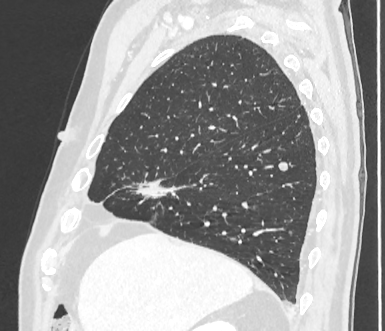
CT of the chest, sagittal reconstruction, lung window settings.
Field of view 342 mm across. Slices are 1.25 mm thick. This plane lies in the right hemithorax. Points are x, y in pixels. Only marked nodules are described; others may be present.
{"findings": "There are two pulmonary nodules on this plane. (1) Solid pulmonary nodule, 9 mm, in the mid zone of the right lung, posteriorly, at (282, 165). (2) Pulmonary nodule, 4 mm, in the right lower lung, posterior, at (290, 232).", "impression": "Two pulmonary nodules, the largest 9 mm on this plane."}